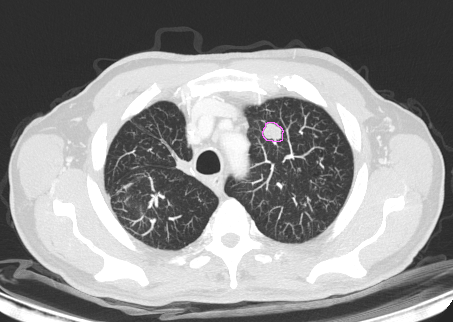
Chest CT, contrast-enhanced, axial MIP over 9 mm, lung window.
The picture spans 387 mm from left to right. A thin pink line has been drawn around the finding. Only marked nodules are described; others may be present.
FINDINGS: This projection shows a solid nodule of about 1.9 x 1.5 cm in the left upper lobe, anteriorly.
Conclusion: Left upper lobe: solid nodule, 1.9 cm.